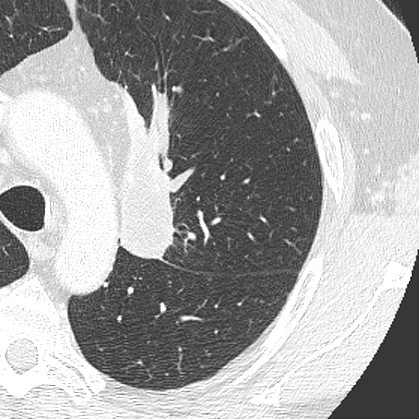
Thoracic CT, enlarged transverse slice, lung window.
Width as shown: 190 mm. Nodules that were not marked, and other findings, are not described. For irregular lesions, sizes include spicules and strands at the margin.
Findings: This slice shows a solid mass of about 7.7 x 3.0 cm in the lung.